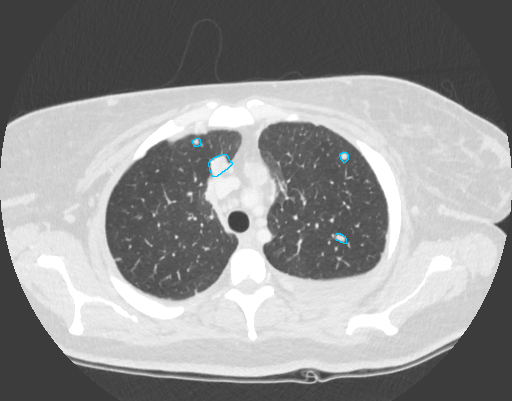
Chest CT, contrast-enhanced, axial slice at the level of the upper lung zones, lung window.
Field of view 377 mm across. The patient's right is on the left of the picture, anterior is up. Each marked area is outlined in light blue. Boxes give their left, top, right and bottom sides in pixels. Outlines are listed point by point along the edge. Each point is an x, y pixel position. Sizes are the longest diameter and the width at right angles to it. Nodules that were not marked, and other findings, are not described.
Findings: This slice shows four pulmonary nodules. (1) 5 mm nodule in the right upper lung, anteriorly, against the costal pleura, within left=193, top=139, right=199, bottom=145. (2) 18 by 14 mm nodule in the right upper lung, anteriorly, abutting the mediastinal or hilar structures, outline (225, 155) (214, 158) (209, 163) (213, 175) (216, 175) (231, 163) (229, 162). (3) Nodule, 9 by 5 mm, in the left upper zone, posteriorly, away from the chest wall, within left=336, top=234, right=345, bottom=242. (4) Nodule, 6 mm, in the left upper zone, anteriorly, subpleural, within left=340, top=153, right=347, bottom=161.
IMPRESSION: Four pulmonary nodules in both lungs, the largest 18 mm on this slice.